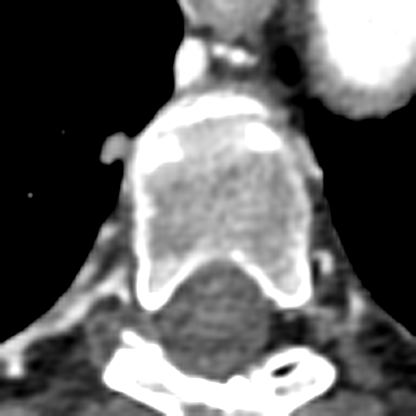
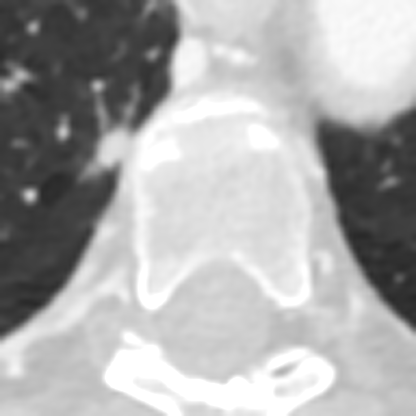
Chest CT, targeted transverse slice, shown in a soft-tissue window and a lung window.
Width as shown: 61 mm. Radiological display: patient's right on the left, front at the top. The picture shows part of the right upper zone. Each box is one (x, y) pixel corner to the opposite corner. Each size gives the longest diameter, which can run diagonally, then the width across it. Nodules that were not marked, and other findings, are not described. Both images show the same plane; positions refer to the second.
Findings: Nodule in the upper zone of the right lung, about 0.5 x 0.3 cm. Position: (101, 134) to (129, 164).
Conclusion: Upper zone of the right lung: nodule, mean diameter 0.4 cm.